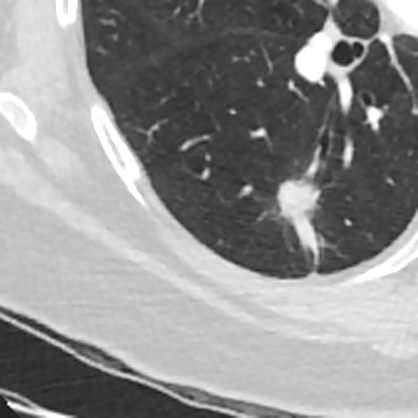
CT of the lungs, enlarged transverse slice, lung window.
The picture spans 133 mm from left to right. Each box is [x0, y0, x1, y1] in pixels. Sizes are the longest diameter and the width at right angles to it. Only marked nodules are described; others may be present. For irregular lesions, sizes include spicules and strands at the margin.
This slice shows an irregular nodule or cluster of touching nodules of about 2.4 x 1.4 cm in the lung. Its bounding box is [282, 186, 320, 255].